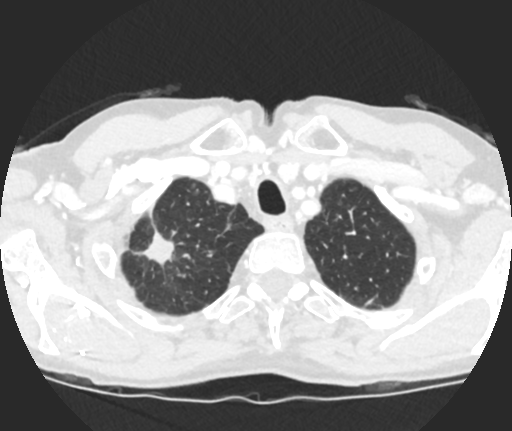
CT of the lungs, transverse slice, lung window.
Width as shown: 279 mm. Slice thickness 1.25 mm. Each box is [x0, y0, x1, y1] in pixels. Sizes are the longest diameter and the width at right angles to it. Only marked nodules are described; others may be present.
On this image: A solid nodule is seen in the apical zone of the right lung; it measures about 1.7 x 1.6 cm on this slice. It is of uniform soft-tissue density and hides the vessels within it. Its bounding box is [144, 232, 172, 262].